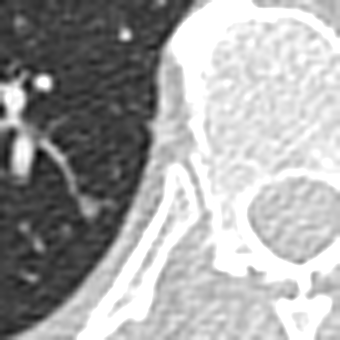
CT of the chest, targeted axial slice, lung window (level -450, width 1500 HU).
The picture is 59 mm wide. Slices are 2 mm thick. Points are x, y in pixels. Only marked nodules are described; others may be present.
A nodule is seen in the lung; it measures about 7 x 5 mm on this slice. It lies at (92, 207).